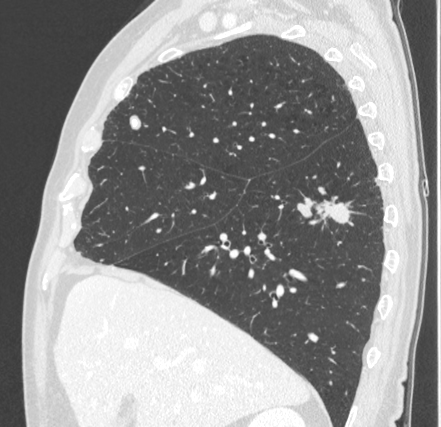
Chest CT, contrast-enhanced, sagittal reconstruction, lung window (level -600, width 1600 HU).
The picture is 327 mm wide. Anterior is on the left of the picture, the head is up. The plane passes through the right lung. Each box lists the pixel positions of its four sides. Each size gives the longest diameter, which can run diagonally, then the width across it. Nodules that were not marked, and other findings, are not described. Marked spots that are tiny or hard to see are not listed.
FINDINGS: A pulmonary nodule is seen in the right upper lobe, anteriorly; it measures about 12 by 10 mm on this plane. Position: left=129, top=116, right=141, bottom=130.
Summary: 12 mm pulmonary nodule in the right upper lobe.